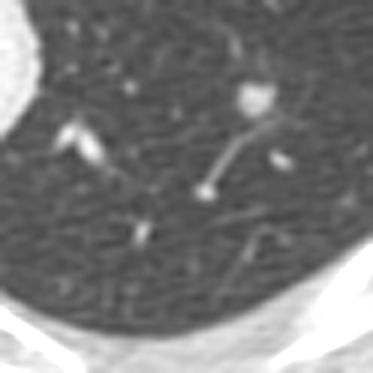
Thoracic CT, targeted axial image, lung window.
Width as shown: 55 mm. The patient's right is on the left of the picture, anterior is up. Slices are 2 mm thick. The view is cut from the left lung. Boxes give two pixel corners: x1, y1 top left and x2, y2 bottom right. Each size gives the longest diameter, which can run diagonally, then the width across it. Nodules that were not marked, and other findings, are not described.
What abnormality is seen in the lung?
This slice shows a solid nodule of about 5 mm in the left lung. It is larger on the slices above.
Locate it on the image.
Its bounding box is x1=247 y1=90 x2=276 y2=113.